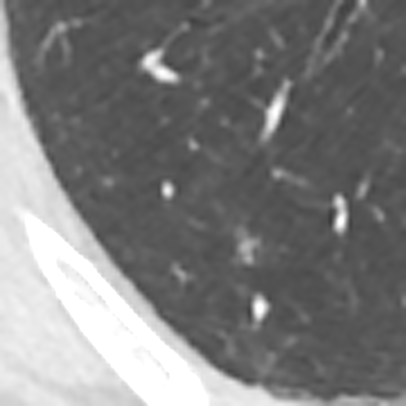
CT of the chest, five magnified axial slices from top to bottom, lung window.
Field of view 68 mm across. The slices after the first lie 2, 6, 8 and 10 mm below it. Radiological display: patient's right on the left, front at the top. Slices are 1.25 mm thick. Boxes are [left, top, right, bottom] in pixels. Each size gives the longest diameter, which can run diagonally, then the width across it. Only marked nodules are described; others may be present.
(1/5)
A solid nodule is seen in the lung; it measures about 6 x 4 mm on this slice. Its bounding box is [239, 235, 261, 268].
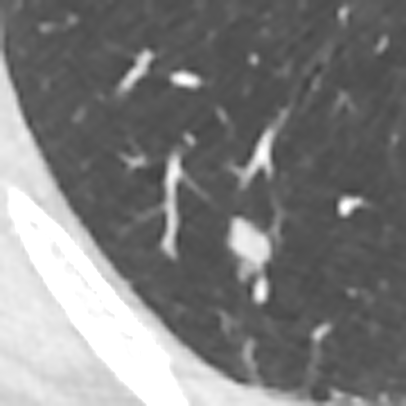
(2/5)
A solid nodule is seen in the lung; it measures about 11 x 7 mm on this slice. Its bounding box is [230, 217, 270, 281].
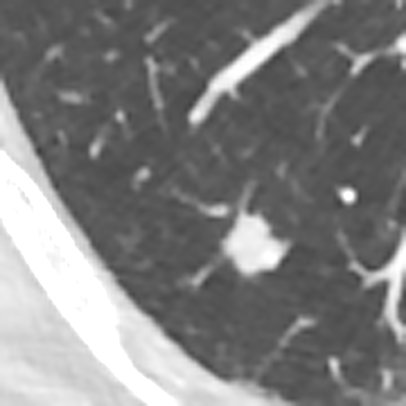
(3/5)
There is a solid nodule in the lung, measuring about 12 x 11 mm. Location on the image: [221, 212, 292, 279].
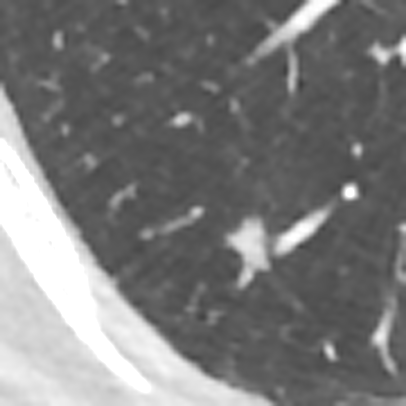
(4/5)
Solid nodule in the lung, about 10 x 8 mm. Location on the image: [226, 214, 274, 274].
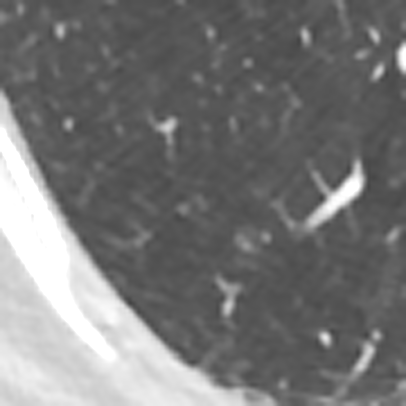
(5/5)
A solid nodule is seen in the lung; it measures about 4 mm on this slice. Location on the image: [236, 230, 256, 252].
Impression: Solid nodule in the lung, up to 12 mm on these images.